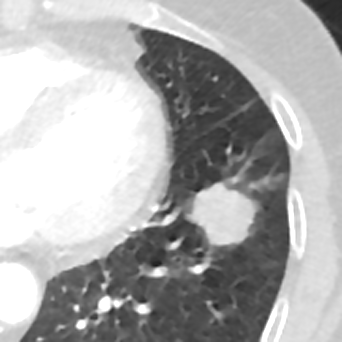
CT of the lungs, enlarged transverse slice, lung window.
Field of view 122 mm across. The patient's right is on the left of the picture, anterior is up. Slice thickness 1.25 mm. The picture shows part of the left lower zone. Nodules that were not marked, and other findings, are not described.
There is a solid nodule in the left lower lung, measuring about 22 x 20 mm.